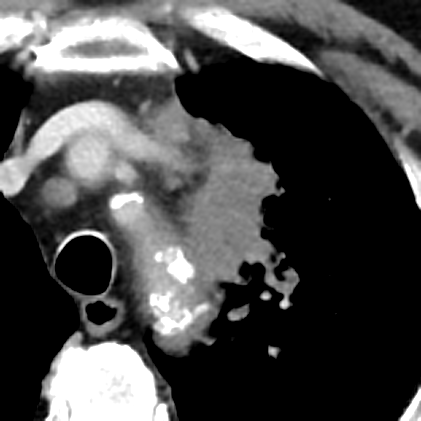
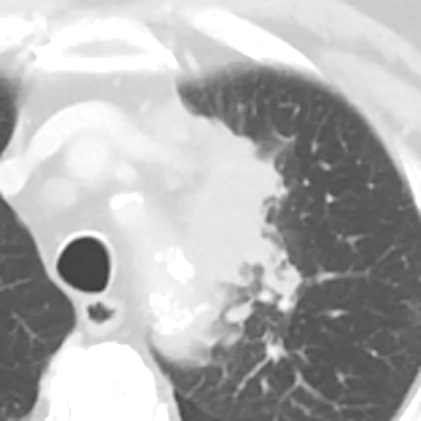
Chest CT, enlarged axial image, mediastinal window, then lung window.
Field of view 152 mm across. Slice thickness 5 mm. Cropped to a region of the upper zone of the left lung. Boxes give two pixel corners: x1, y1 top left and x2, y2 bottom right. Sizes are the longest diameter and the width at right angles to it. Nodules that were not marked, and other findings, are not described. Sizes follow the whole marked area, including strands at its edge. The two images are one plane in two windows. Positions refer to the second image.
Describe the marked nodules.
This slice shows at least two lesions. (1) Group of merging nodules or irregular mass, 91 x 55 mm, in the left upper lung, against the mediastinum or hilum, within x1=148 y1=112 x2=299 y2=363. (2) Nodule, 9 x 7 mm, in the left lung, surrounded by aerated lung, within x1=267 y1=343 x2=288 y2=363.